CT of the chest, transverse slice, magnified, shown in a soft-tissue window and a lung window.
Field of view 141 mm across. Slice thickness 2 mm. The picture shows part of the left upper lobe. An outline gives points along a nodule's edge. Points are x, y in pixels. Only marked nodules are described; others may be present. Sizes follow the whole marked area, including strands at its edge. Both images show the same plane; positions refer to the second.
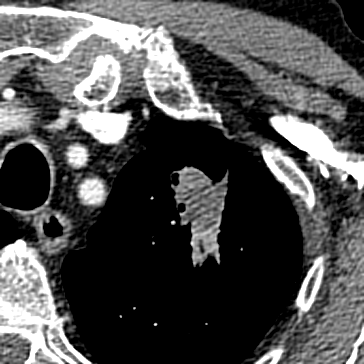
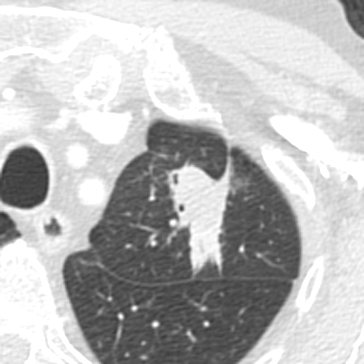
On this image: There is an irregular solid lung mass in the left upper lobe, measuring about 4.0 x 2.8 cm. It is of uniform soft-tissue density and hides the vessels within it. It is of soft-tissue attenuation, about 40 HU. Its edge follows 185,166 172,172 179,174 172,187 176,203 185,205 181,224 190,223 192,263 208,254 219,263 216,234 227,171 213,184 201,170.
Summary: Left upper lobe: solid lung mass, 4.0 cm.